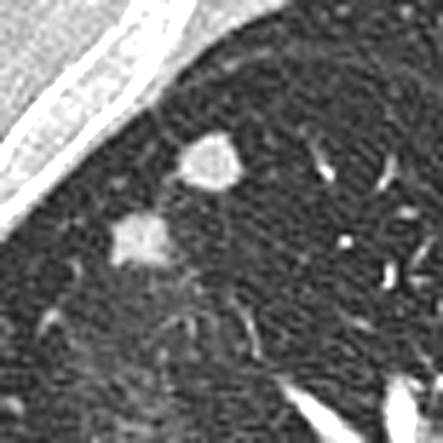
CT of the chest, axial slice, magnified, lung window (level -500, width 1500 HU).
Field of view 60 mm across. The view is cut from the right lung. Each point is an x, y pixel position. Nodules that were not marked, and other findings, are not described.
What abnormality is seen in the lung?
A solid nodule is seen in the right lung, subpleural; it measures about 0.8 x 0.7 cm on this slice.
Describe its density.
It is of uniform soft-tissue density and hides the vessels within it.
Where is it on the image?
Position: (213, 166).